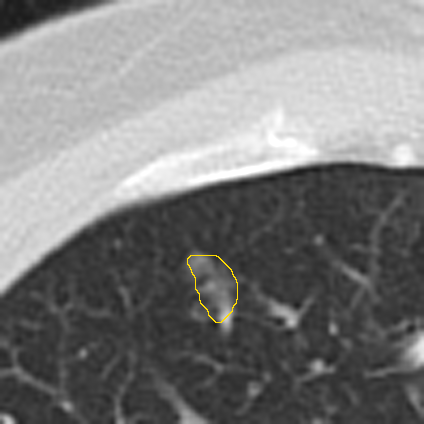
Chest CT, targeted axial image, lung window.
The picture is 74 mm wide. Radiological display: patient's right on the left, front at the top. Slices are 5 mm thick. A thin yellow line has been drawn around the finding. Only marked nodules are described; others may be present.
Description: This slice shows a nodule of about 12 by 7 mm in the lung.